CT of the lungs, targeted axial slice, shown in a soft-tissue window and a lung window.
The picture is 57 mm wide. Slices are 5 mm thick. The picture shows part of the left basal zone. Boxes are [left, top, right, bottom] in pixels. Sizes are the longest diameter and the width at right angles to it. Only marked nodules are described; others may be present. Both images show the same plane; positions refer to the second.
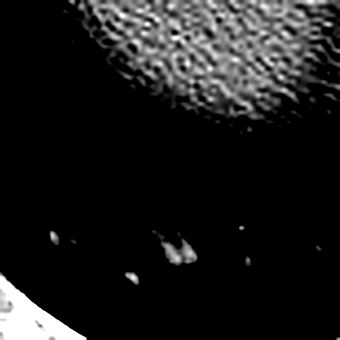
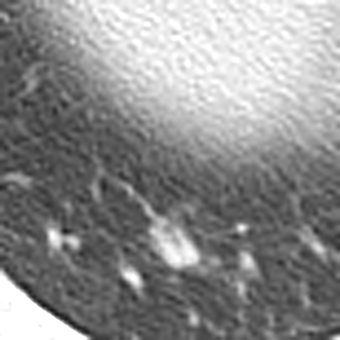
This slice shows a lung nodule of about 11 x 8 mm in the left basal lung, away from the chest wall. Position: [150, 221, 205, 273].